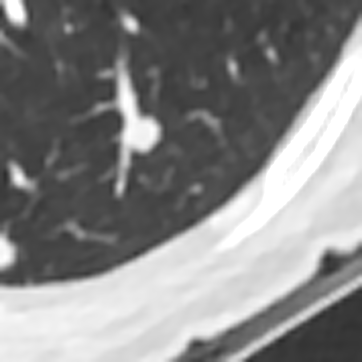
Thoracic CT, magnified axial image, lung window.
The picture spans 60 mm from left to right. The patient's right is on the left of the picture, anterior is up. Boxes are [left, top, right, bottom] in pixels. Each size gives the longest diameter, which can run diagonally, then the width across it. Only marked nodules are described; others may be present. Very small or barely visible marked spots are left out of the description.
On this image: A solid nodule is seen in the lung; it measures about 0.5 x 0.4 cm on this slice. Location on the image: [134, 122, 158, 152].